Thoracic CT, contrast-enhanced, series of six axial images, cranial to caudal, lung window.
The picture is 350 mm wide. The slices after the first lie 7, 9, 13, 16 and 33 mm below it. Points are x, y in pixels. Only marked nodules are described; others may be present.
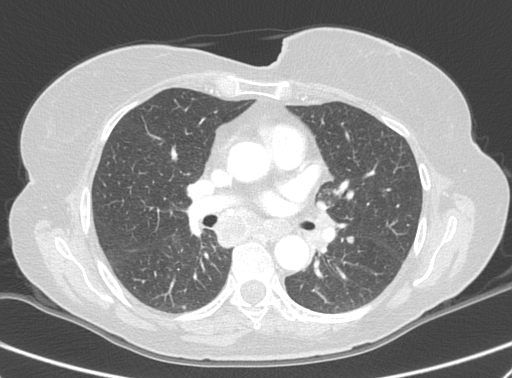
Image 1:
This slice shows a lung nodule of about 0.6 x 0.5 cm in the left mid lung. Location on the image: (350, 239).
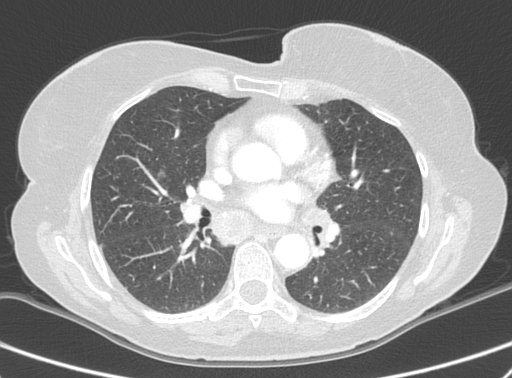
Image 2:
This slice shows a lung nodule of about 0.6 x 0.4 cm in the mid zone of the right lung. It is larger on the slices below. It lies at (161, 174).
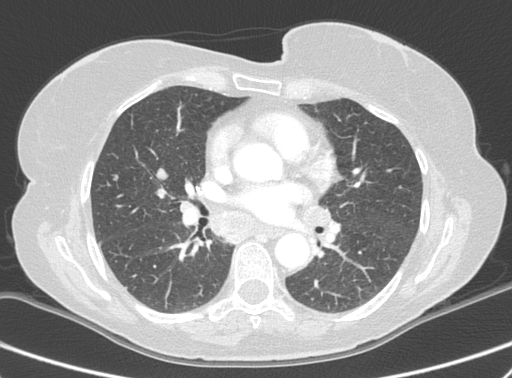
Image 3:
There is a lung nodule in the right mid zone, surrounded by aerated lung, measuring about 1.0 x 0.8 cm. It lies at (161, 174).
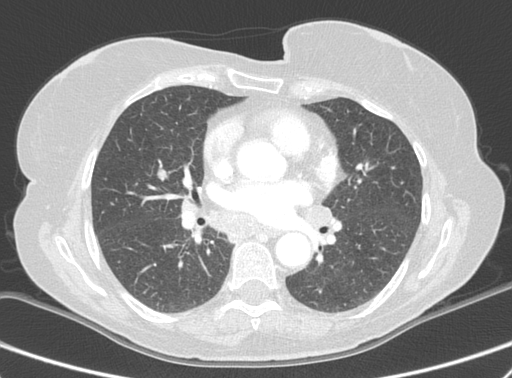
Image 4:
There is a lung nodule in the right mid zone, measuring about 0.8 x 0.6 cm. It lies at (162, 174).
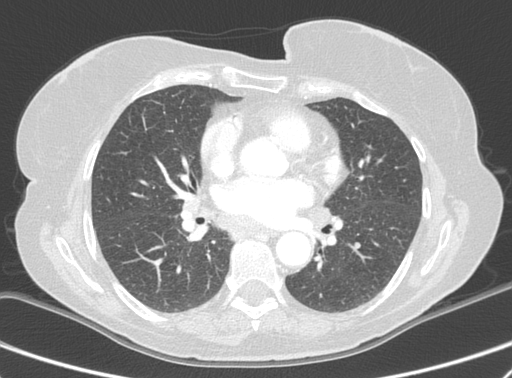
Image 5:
There is a lung nodule in the left mid zone, surrounded by aerated lung, measuring about 0.5 x 0.5 cm. Position: (358, 246).
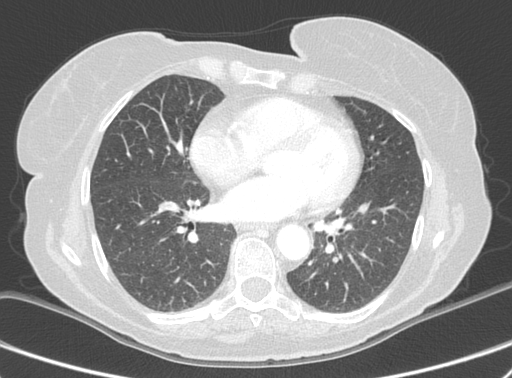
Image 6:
Lung nodule in the left lung, posteriorly, away from the chest wall, about 0.5 x 0.4 cm. Location on the image: (336, 259).
Summary: These slices show multiple nodules in both lungs.